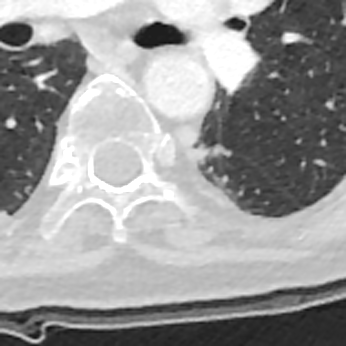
Thoracic CT, four enlarged axial slices from top to bottom, lung window.
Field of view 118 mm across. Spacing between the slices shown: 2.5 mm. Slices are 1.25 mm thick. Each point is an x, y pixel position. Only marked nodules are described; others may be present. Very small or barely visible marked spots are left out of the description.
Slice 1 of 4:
A solid nodule is seen in the lung; it measures about 0.8 x 0.6 cm on this slice. It is larger on the slices below. Location on the image: (200, 155).
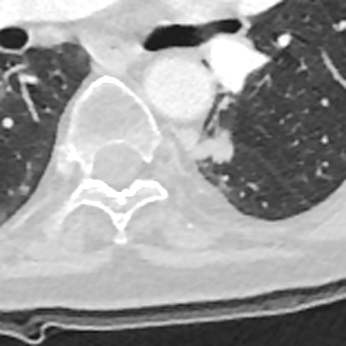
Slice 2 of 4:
This slice shows two pulmonary nodules. (1) 0.4 x 0.3 cm nodule, at (24, 190). (2) 1.6 x 1.2 cm solid nodule, abutting the mediastinal or hilar structures, at (219, 149).
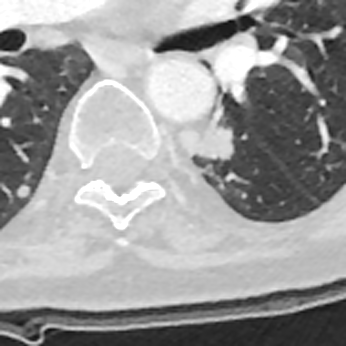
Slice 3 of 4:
At least two nodules are seen on this slice. (1) 0.6 x 0.5 cm nodule, abutting the mediastinal or hilar structures, at (24, 192). (2) Solid nodule, 1.5 x 1.4 cm, abutting the mediastinal or hilar structures, at (217, 145).
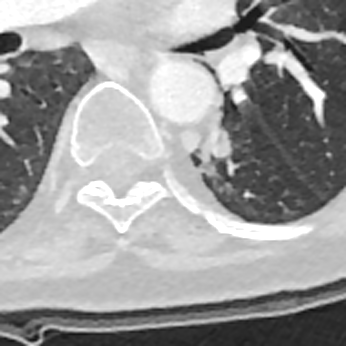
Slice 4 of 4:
There is a lobulated or irregular solid nodule in the lung, abutting the mediastinal or hilar structures, measuring about 1.7 x 1.1 cm. It is dense throughout, with no ground-glass part.
Impression: Multiple pulmonary nodules.